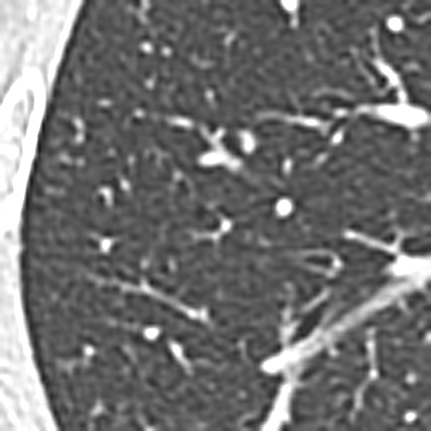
Chest CT, targeted transverse slice, lung window.
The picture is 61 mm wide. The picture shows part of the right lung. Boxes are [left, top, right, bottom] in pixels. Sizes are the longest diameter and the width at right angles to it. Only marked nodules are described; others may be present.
A nodule is seen in the right lung, away from the chest wall; it measures about 4 mm on this slice. Location on the image: [238, 129, 257, 156].